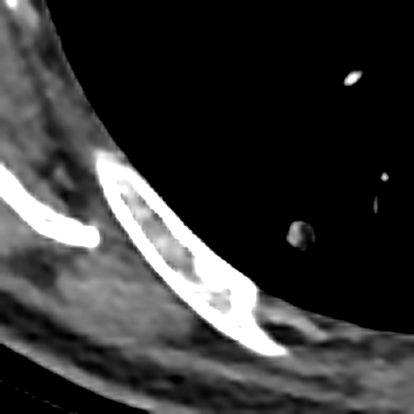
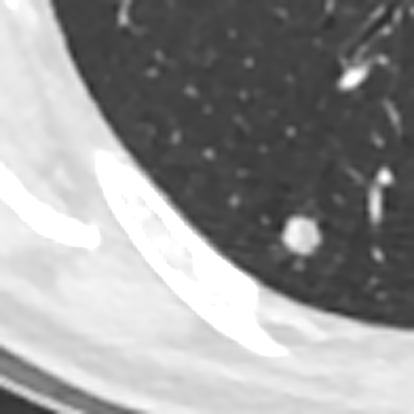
CT of the chest, enlarged axial slice, shown in a soft-tissue window and a lung window.
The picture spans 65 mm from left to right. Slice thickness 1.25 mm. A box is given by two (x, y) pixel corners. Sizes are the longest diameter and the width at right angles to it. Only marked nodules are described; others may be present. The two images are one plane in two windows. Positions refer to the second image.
- Findings: A solid nodule is seen in the lung, close to the pleura; it measures about 6 mm on this slice.
- Appearance: Distance to the pleura is about 7 mm.
- Position: It lies within (283, 215)-(320, 252).
- Impression: Solid nodule in the lung, 6 mm in average diameter.